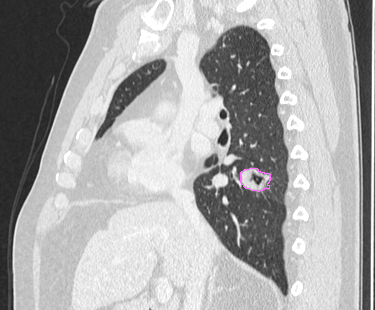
CT of the chest, sagittal reformat, lung window settings.
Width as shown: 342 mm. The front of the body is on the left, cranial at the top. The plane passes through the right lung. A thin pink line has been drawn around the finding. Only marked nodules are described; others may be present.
Description: There is a solid nodule in the right lung, posterior, measuring about 2.8 x 2.0 cm.
Impression: Solid nodule in the right lung, 2.8 cm.